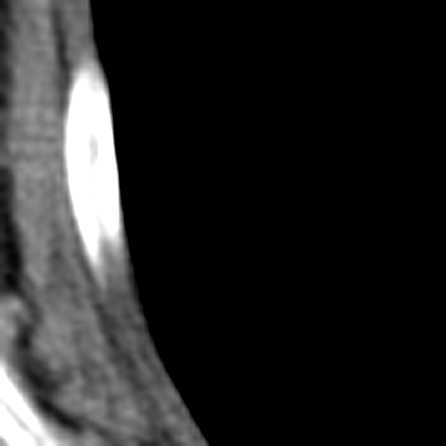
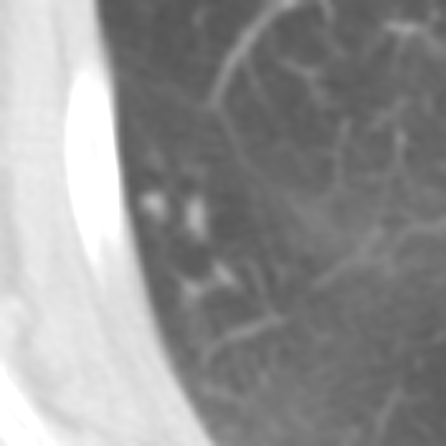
Thoracic CT, magnified axial slice, shown in a soft-tissue window and a lung window.
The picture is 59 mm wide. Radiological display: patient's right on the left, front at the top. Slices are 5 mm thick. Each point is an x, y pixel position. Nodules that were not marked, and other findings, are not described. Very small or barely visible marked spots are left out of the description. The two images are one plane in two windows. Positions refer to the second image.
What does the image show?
A nodule is seen in the lung, subpleural; it measures about 0.4 x 0.2 cm on this slice.
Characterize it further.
Distance to the pleura is about 2 mm.
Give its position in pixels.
It lies at (154, 204).